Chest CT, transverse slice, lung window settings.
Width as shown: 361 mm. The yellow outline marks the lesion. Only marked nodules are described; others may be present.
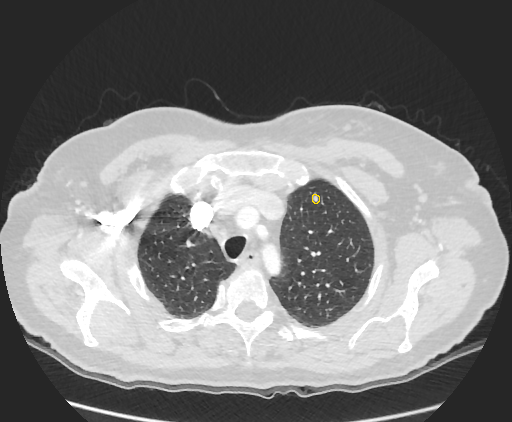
Findings: There is a lung nodule in the left upper lung, anterior, measuring about 5 mm.